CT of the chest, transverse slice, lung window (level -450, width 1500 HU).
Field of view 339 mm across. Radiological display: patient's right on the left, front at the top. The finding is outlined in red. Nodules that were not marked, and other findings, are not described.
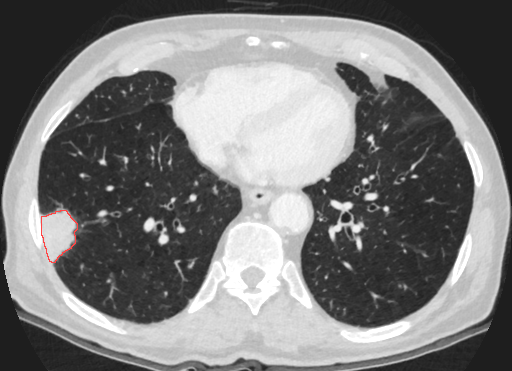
Findings: A solid mass is seen in the right lower lobe; it measures about 3.5 x 2.5 cm on this slice.